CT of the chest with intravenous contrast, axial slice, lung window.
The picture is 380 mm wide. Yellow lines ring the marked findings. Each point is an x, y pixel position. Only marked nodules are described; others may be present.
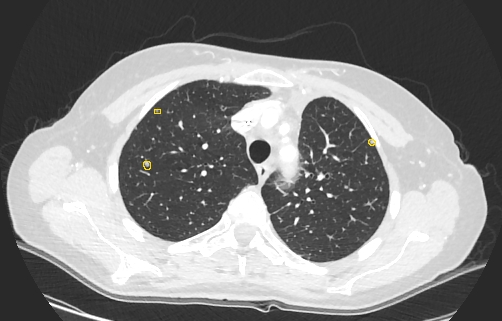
There are three pulmonary nodules on this slice. (1) 0.6 x 0.5 cm pulmonary nodule in the right upper lung, peripheral, at (147, 165). (2) Pulmonary nodule, 0.4 x 0.3 cm, in the right upper zone, anteriorly, at (156, 111). (3) Pulmonary nodule, 0.4 x 0.4 cm, in the left upper lung, against the costal pleura, at (371, 142).